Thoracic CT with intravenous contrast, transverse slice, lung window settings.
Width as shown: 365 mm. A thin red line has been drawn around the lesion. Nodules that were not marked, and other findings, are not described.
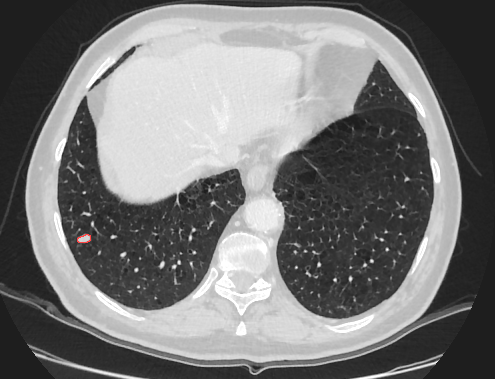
Description: There is a solid nodule in the right basal lung, posterior, close to the pleura, measuring about 0.9 x 0.4 cm. It is dense throughout, with no ground-glass part.